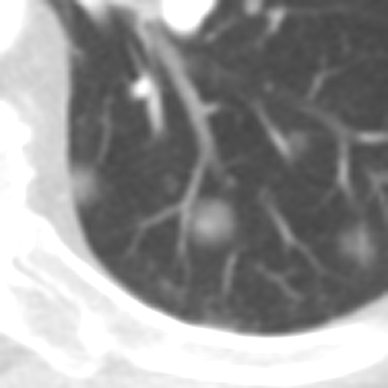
Thoracic CT, axial image, magnified, lung window (level -550, width 1400 HU).
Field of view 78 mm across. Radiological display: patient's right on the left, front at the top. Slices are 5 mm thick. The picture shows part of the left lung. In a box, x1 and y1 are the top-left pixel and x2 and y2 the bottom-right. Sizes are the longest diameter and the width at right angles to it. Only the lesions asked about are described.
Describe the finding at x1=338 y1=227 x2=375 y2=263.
Lung nodule in the left lung, about 8 mm.
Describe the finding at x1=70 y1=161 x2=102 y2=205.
Lung nodule in the left lung, about 9 x 7 mm.
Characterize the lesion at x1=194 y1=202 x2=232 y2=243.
Solid lung nodule in the left lung, about 10 x 9 mm.